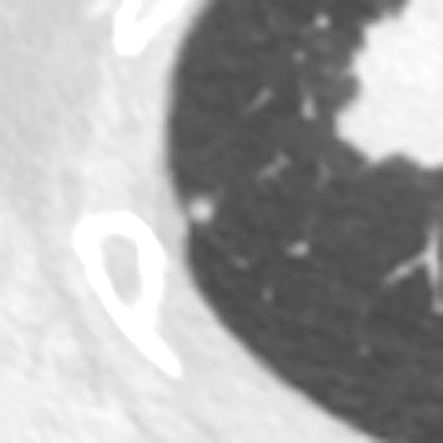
Chest CT, enlarged axial image, lung window.
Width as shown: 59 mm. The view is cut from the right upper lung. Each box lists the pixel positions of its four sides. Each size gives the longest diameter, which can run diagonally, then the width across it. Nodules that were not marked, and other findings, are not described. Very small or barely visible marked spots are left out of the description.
Findings: A nodule is seen in the upper zone of the right lung; it measures about 0.3 x 0.2 cm on this slice. It lies within left=192, top=206, right=215, bottom=220.